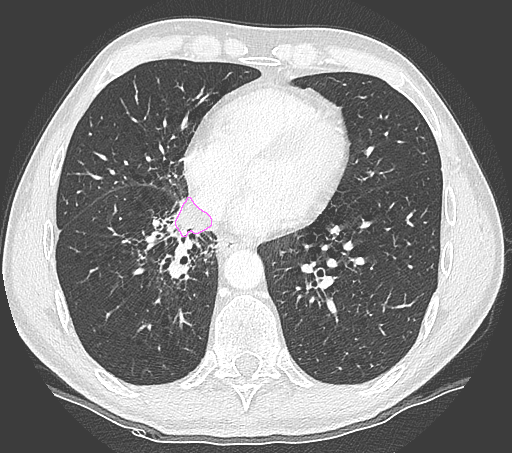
Thoracic CT, contrast-enhanced, transverse slice, lung window.
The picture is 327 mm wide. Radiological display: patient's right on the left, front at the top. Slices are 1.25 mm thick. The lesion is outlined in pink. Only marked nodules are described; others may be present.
This slice shows a solid mass of about 24 x 22 mm in the right lung.